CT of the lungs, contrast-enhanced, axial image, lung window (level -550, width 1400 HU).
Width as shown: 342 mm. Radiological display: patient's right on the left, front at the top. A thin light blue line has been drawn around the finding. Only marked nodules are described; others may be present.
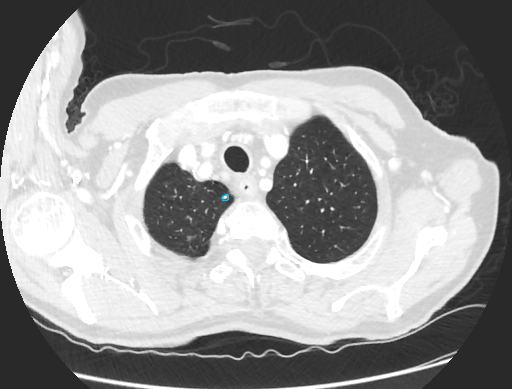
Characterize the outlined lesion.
This slice shows a nodule of about 0.4 x 0.3 cm in the right apical zone.